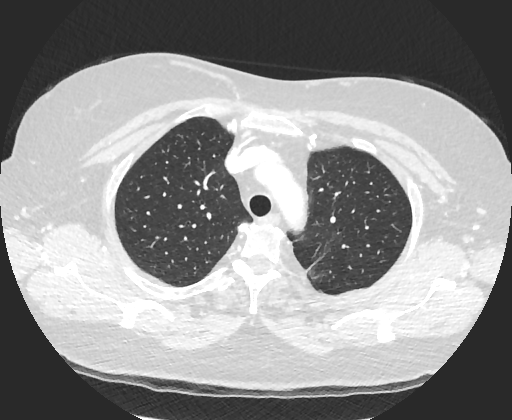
CT of the lungs with intravenous contrast, series of seven axial images, cranial to caudal, lung window settings.
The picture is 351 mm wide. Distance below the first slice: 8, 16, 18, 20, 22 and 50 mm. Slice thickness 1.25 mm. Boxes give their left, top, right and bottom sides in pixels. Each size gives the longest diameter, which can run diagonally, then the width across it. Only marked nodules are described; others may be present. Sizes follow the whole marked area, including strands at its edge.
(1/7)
No nodule is marked on this slice.
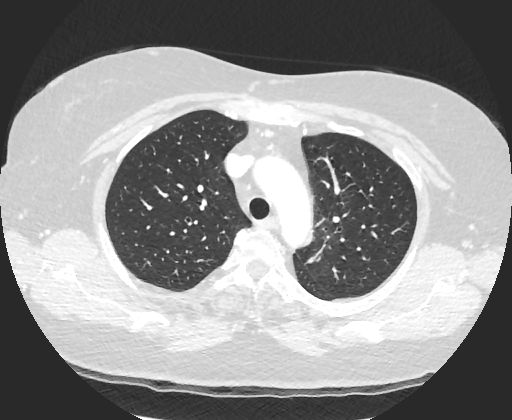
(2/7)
No nodule is recorded at this level.
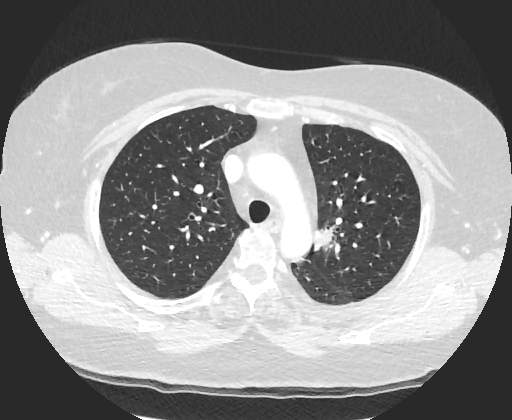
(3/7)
This slice shows a solid nodule of about 17 by 10 mm in the left upper lung. It lies within left=314, top=228, right=333, bottom=244.
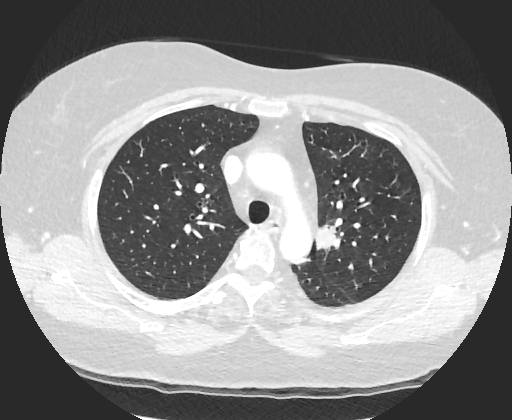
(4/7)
Irregular solid nodule in the upper zone of the left lung, against the mediastinum or hilum, about 19 by 19 mm. It is dense throughout, with no ground-glass part. Its bounding box is left=316, top=227, right=340, bottom=249.
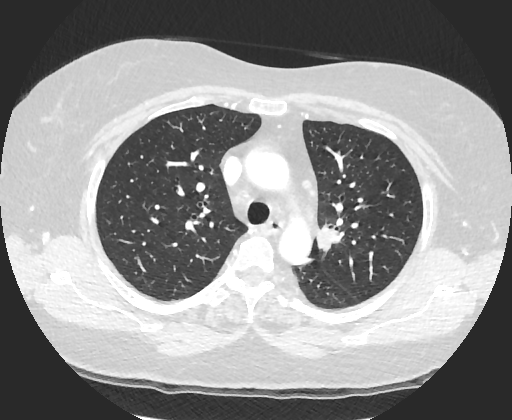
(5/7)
Solid nodule in the left upper lung, abutting the mediastinal or hilar structures, about 18 by 16 mm. Position: left=317, top=226, right=339, bottom=251.
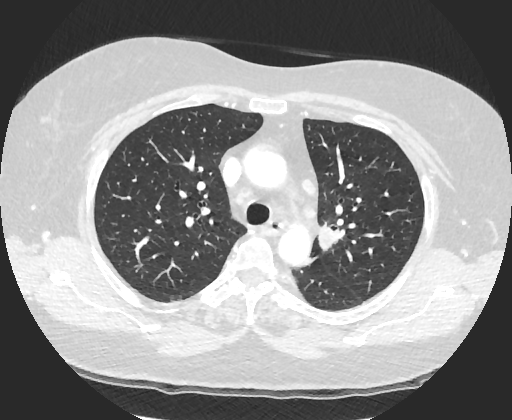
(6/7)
This slice shows a lobulated or irregular solid nodule of about 20 by 15 mm in the left upper lung, abutting the mediastinal or hilar structures. It lies within left=319, top=222, right=340, bottom=251.
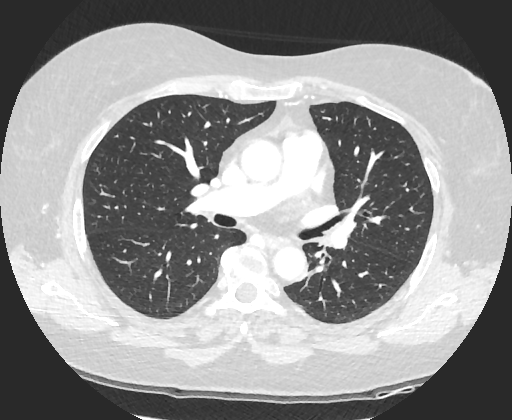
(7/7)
No nodule is recorded at this level.
Summary: Solid nodule in the upper zone of the left lung, up to 20 mm on these images.